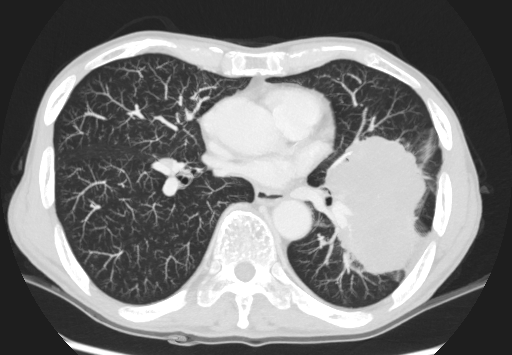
Thoracic CT with intravenous contrast, axial maximum intensity projection, 10 mm slab, lung window settings.
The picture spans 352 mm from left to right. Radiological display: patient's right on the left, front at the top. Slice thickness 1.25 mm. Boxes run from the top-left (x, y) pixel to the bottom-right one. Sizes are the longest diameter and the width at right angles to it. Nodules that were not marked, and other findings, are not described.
On this image: Solid mass in the left mid lung, about 102 x 74 mm. Location on the image: (324, 135) to (426, 276).
Summary: Solid mass in the left mid zone, 102 mm.